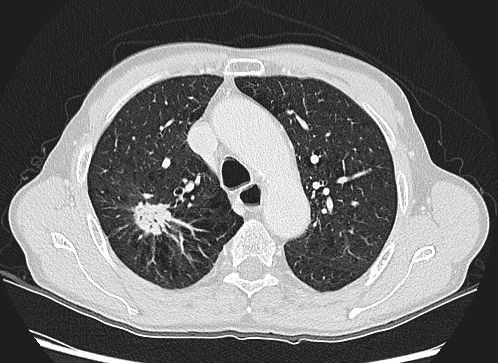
CT of the chest with intravenous contrast, series of four axial images, cranial to caudal, lung window settings.
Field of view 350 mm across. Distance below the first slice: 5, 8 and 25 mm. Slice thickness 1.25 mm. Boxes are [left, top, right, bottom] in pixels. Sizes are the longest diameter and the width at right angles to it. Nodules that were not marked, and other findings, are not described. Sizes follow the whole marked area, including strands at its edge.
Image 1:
There is a lobulated or irregular solid nodule in the right upper lobe, away from the chest wall, measuring about 29 x 26 mm. It lies within [134, 202, 173, 234].
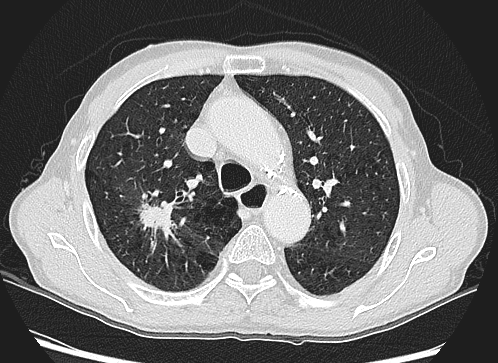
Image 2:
It measures about 23 x 17 mm on this slice. It lies within [139, 205, 170, 229].
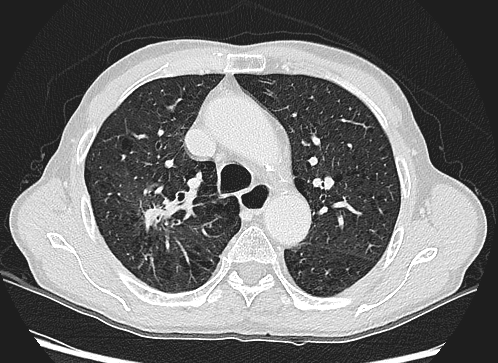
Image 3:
It measures about 20 x 12 mm on this slice. Position: [144, 209, 166, 232].
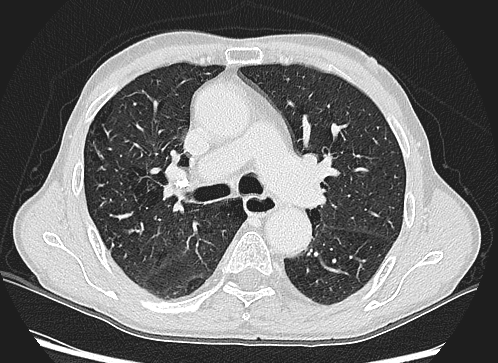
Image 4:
No marked nodule on this slice.
Conclusion: Solid nodule in the right upper lobe, up to 29 mm on these images.